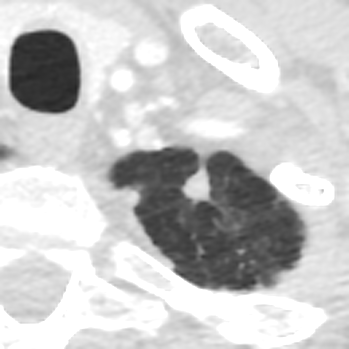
Thoracic CT, eight enlarged axial slices from top to bottom, lung window (level -500, width 1500 HU).
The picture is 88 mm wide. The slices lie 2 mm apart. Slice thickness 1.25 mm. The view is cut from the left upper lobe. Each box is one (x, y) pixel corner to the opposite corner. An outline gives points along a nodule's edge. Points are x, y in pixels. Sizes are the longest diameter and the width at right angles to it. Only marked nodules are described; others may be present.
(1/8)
Solid pulmonary nodule in the left upper lobe, about 8 mm. Position: (185, 169) to (208, 199).
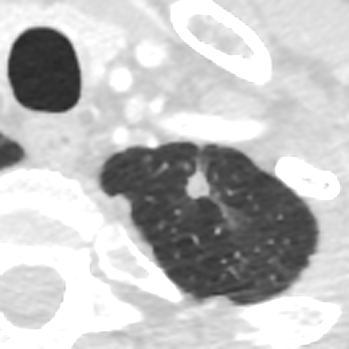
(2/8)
This slice shows a solid pulmonary nodule of about 7 mm in the left upper lobe. Location on the image: (188, 172) to (211, 198).
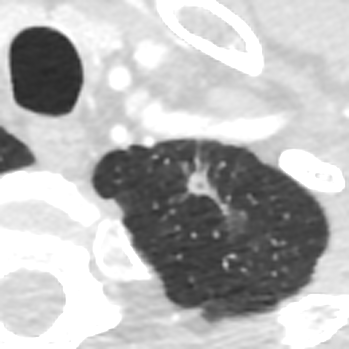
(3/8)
Solid pulmonary nodule in the left upper lobe, about 6 mm. It is larger on the slices above. Position: (191, 172) to (208, 194).
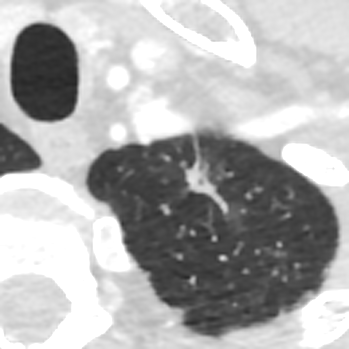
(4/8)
This slice shows a solid pulmonary nodule of about 10 by 5 mm in the left upper lobe. Position: (188, 161) to (216, 195).
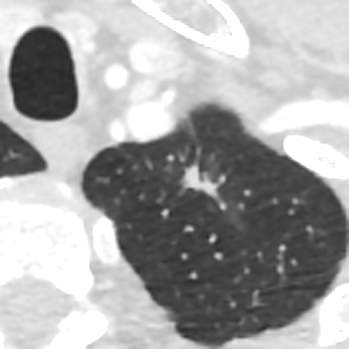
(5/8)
A solid pulmonary nodule is seen in the left upper lobe; it measures about 10 by 5 mm on this slice. Location on the image: (185, 169) to (216, 198).
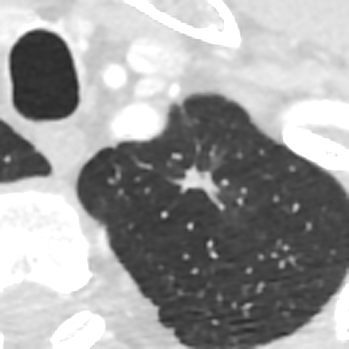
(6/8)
There is a solid pulmonary nodule in the left upper lobe, measuring about 12 by 7 mm. It is of uniform soft-tissue density and hides the vessels within it. Its edge follows 173,181 181,182 185,190 202,187 216,204 214,194 218,191 205,172 192,169.
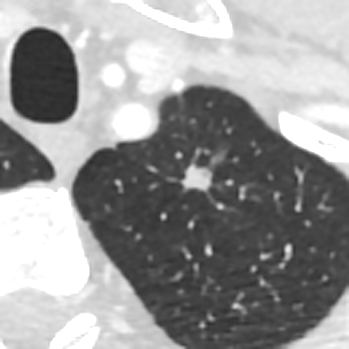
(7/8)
A solid pulmonary nodule is seen in the left upper lobe; it measures about 7 mm on this slice. Location on the image: (185, 166) to (208, 189).
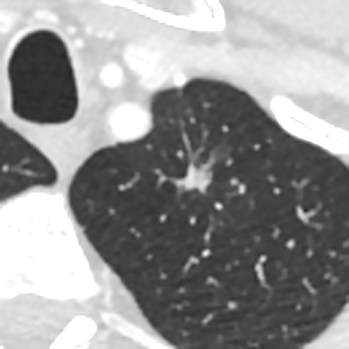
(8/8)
There is a solid pulmonary nodule in the left upper lobe, measuring about 9 mm. Position: (180, 165) to (213, 195).
Conclusion: Solid pulmonary nodule in the left upper lobe, up to 12 mm on these images.